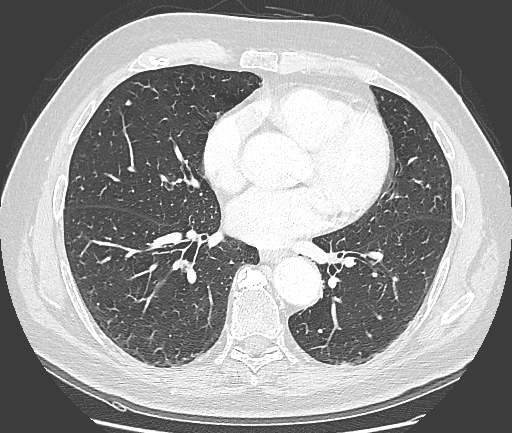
Thoracic CT, transverse slice, lung window settings.
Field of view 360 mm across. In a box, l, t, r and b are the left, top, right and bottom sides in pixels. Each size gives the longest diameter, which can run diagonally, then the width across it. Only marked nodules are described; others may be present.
- Findings: There is a nodule in the right lung, anterior, measuring about 5 mm.
- Position: l=125, t=100, r=131, b=105.
- Impression: Right lung: nodule, 5 mm.